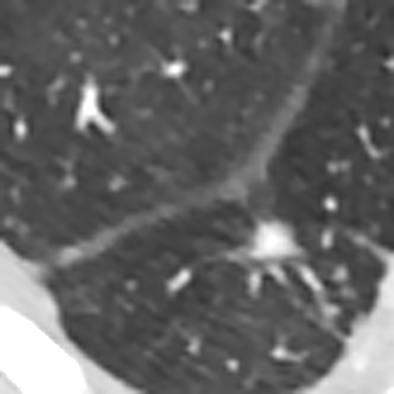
CT of the lungs, enlarged axial slice, lung window (level -550, width 1400 HU).
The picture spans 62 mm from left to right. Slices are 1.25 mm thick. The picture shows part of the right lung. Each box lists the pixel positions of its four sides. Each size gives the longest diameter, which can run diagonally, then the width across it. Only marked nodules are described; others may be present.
{"findings": "There is a solid lesion in the right lung, away from the chest wall, measuring about 0.8 x 0.7 cm.", "position": "It lies within left=256, top=219, right=303, bottom=260.", "impression": "Solid lesion in the right lung, 0.7 cm in average diameter."}